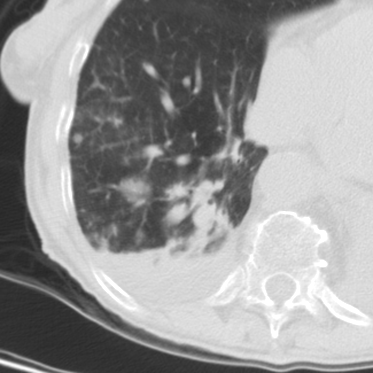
CT of the lungs, magnified axial slice, lung window settings.
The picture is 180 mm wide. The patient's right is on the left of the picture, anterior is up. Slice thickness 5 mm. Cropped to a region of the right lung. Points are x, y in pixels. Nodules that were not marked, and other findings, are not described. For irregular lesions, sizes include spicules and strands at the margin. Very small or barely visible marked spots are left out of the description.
On this image: This slice shows at least six lesions. (1) Nodule, 0.6 x 0.4 cm, in the right lung, close to the pleura, at (79, 140). (2) Nodule, 0.3 x 0.3 cm, in the right lung, away from the chest wall, at (118, 122). (3) Solid nodule, 1.6 x 1.3 cm, in the right lung, at (136, 191). (4) Nodule, 0.8 x 0.6 cm, in the right lung, away from the chest wall, at (154, 151). (5) Group of merging nodules or irregular mass, 7.6 x 4.2 cm, in the right lung, at (172, 271). (6) 0.6 x 0.5 cm nodule in the right lung, surrounded by aerated lung, at (186, 83).
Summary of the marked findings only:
Multiple pulmonary lesions, up to 7.6 cm here.